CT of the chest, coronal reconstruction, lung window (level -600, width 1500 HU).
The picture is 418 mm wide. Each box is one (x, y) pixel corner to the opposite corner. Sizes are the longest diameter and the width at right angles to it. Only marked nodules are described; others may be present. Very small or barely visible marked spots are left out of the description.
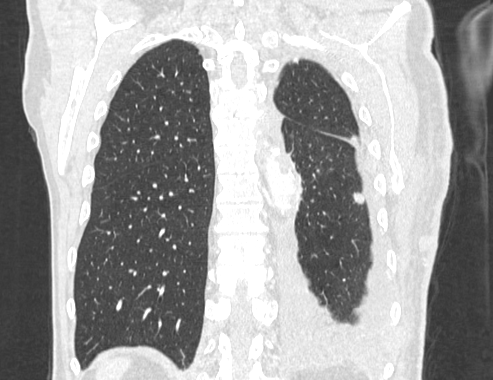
{"findings": "Oval solid nodule in the left mid lung, about 12 by 9 mm.", "appearance": "It is dense throughout, with no ground-glass part.", "position": "(353, 192) to (364, 203).", "impression": "Solid nodule in the left mid lung, 12 mm."}